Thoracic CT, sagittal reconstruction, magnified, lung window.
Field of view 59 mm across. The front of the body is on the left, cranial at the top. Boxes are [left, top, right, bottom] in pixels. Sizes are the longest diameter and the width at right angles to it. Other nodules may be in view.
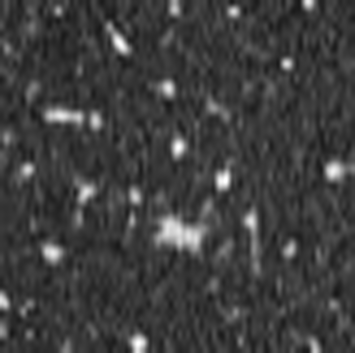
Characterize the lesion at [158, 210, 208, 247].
Part-solid nodule, about 8 mm.